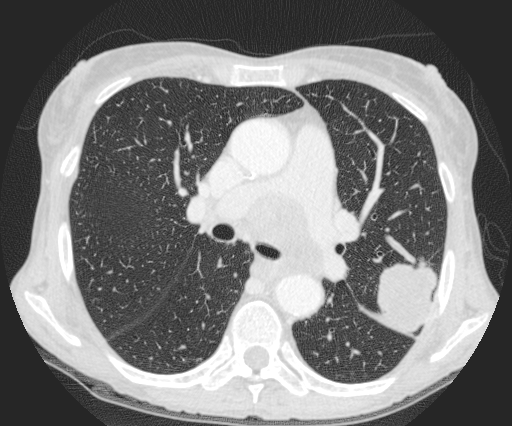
CT of the chest with intravenous contrast, axial slice through the mid lungs, lung window settings.
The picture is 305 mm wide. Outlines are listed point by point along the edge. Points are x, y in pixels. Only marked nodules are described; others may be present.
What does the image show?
A solid mass is seen in the left mid lung; it measures about 4.3 x 3.5 cm on this slice.
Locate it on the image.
Its edge follows (421, 262) (416, 270) (403, 264) (385, 270) (380, 276) (377, 304) (382, 311) (382, 318) (411, 333) (418, 331) (429, 318) (431, 293) (438, 279) (430, 268) (425, 267) (427, 264).